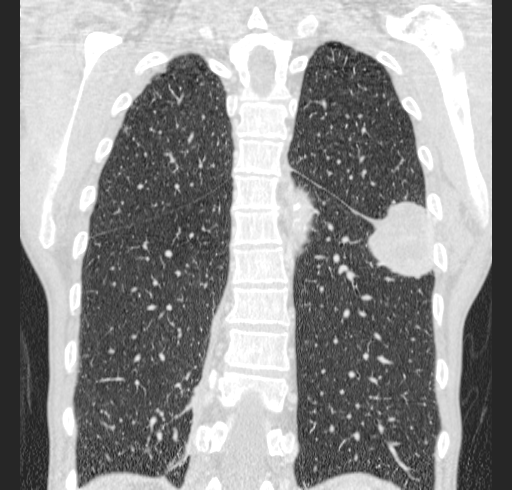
CT of the chest, contrast-enhanced, coronal reformat, lung window (level -500, width 1500 HU).
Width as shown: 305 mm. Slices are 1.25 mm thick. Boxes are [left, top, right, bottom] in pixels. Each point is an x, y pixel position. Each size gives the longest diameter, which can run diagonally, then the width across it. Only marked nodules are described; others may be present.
Findings: There are two pulmonary lesions on this plane. (1) Pulmonary nodule, 4 mm, in the right upper zone, at (126, 128). (2) 48 by 41 mm solid mass in the mid zone of the left lung, within [369, 200, 435, 278].
Conclusion: Two pulmonary lesions, one in each lung, the largest 48 mm on this plane.